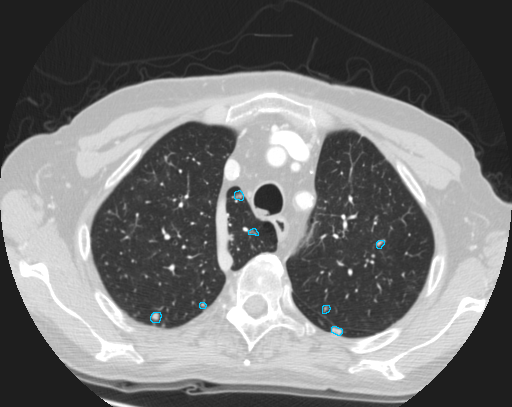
Chest CT, axial image, lung window (level -450, width 1500 HU).
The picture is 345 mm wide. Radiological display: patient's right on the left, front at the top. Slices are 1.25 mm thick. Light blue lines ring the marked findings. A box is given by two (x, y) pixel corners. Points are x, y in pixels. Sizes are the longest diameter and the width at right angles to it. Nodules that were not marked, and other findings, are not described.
This slice shows seven pulmonary nodules. (1) Nodule, 7 mm, in the right upper zone, posterior, within (151, 313)-(160, 321). (2) Nodule, 4 mm, in the upper zone of the right lung, posterior, abutting the mediastinal or hilar structures, at (202, 305). (3) Nodule, 6 mm, in the upper zone of the right lung, against the mediastinum or hilum, within (235, 191)-(242, 199). (4) Nodule, 6 by 4 mm, surrounded by aerated lung, within (249, 229)-(257, 234). (5) 5 mm nodule in the upper zone of the left lung, posterior, within (323, 306)-(329, 312). (6) Nodule, 7 by 4 mm, in the upper zone of the left lung, posterior, within (332, 327)-(341, 334). (7) Nodule, 5 mm, in the upper zone of the left lung, away from the chest wall, within (377, 241)-(383, 247).